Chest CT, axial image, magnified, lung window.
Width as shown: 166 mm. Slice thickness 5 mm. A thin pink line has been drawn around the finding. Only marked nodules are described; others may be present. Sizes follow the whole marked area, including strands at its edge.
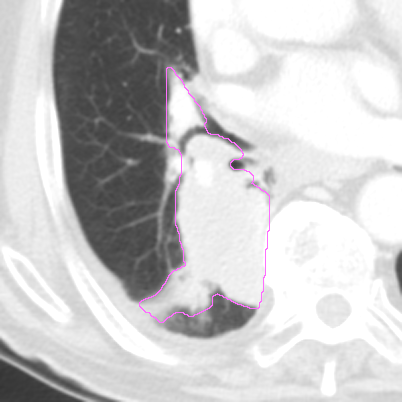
On this image: Group of merging nodules or irregular mass in the lung, about 10.5 x 6.5 cm. It is of uniform soft-tissue density and hides the vessels within it.